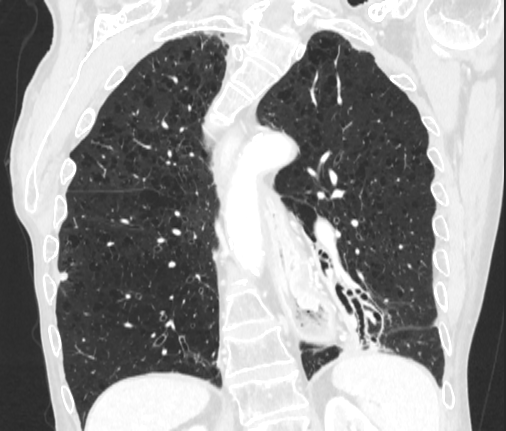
CT of the lungs, coronal reformatted image, lung window.
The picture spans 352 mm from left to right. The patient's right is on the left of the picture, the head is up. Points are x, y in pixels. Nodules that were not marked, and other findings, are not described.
On this image: A solid nodule is seen in the right lung; it measures about 7 mm on this plane. It is of uniform soft-tissue density and hides the vessels within it. It lies at (63, 276).